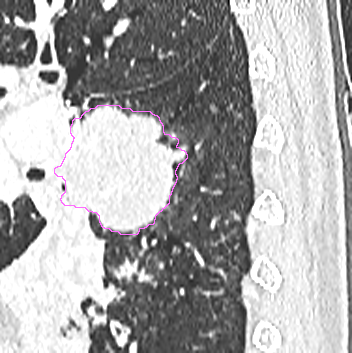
CT of the chest, enlarged sagittal reformatted image, lung window (level -600, width 1500 HU).
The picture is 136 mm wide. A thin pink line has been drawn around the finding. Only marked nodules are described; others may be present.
There is a solid mass in the lung, measuring about 51 by 50 mm.